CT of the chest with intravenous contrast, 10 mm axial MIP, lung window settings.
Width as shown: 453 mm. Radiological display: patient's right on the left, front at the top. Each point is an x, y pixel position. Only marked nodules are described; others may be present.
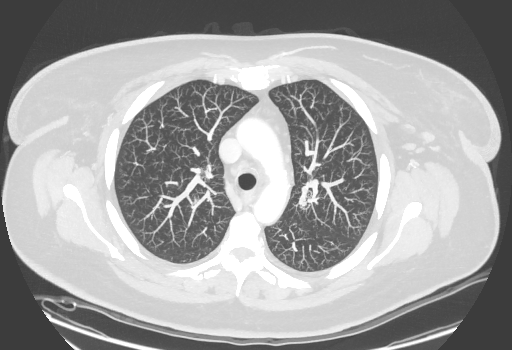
Findings: Solid lesion in the left upper lung, about 1.1 x 1.0 cm. It lies at (303, 204).
IMPRESSION: Left upper zone: solid lesion, 1.1 cm.